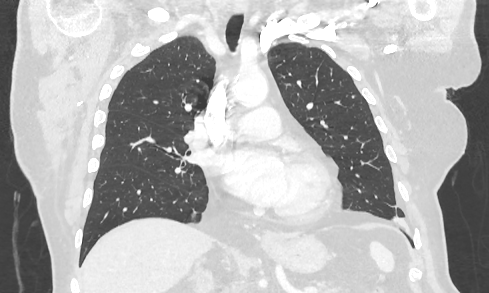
CT of the chest, contrast-enhanced, coronal reconstruction, lung window.
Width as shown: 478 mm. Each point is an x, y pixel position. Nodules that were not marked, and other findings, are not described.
Description: There is a nodule in the left upper zone, measuring about 3 mm. Position: (352, 96).